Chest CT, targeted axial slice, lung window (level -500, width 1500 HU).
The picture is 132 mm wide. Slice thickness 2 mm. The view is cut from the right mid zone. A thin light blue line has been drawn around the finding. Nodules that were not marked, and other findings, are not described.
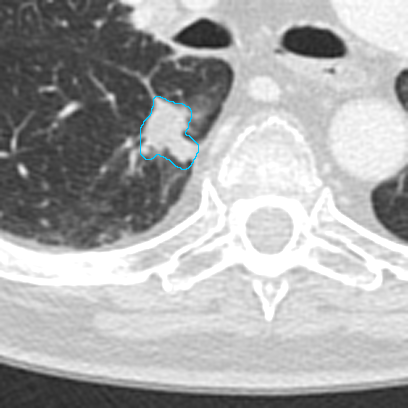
Description: This slice shows a solid nodule of about 24 by 20 mm in the right mid zone. It is dense throughout, with no ground-glass part.
IMPRESSION: Right mid zone: solid nodule, 24 mm.